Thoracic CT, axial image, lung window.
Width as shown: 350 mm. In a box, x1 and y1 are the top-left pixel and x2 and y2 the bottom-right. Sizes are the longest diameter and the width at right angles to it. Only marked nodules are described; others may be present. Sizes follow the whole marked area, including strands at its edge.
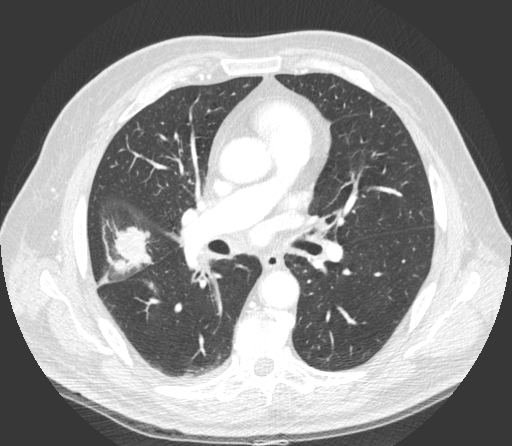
FINDINGS: A solid mass is seen in the mid zone of the right lung; it measures about 33 x 31 mm on this slice. Position: x1=113 y1=227 x2=150 y2=270.